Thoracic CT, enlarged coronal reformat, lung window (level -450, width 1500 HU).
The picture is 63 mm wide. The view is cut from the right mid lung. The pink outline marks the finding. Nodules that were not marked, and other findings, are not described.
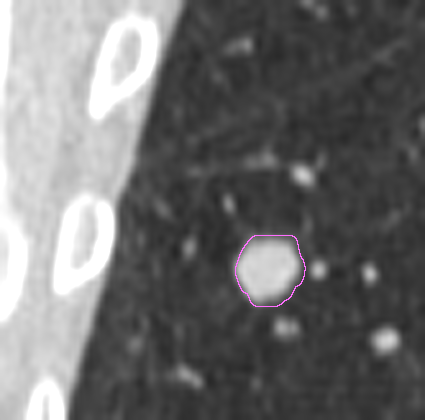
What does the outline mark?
A solid nodule is seen in the right mid zone; it measures about 1.1 x 1.0 cm on this plane.
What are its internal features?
It is of uniform soft-tissue density and hides the vessels within it.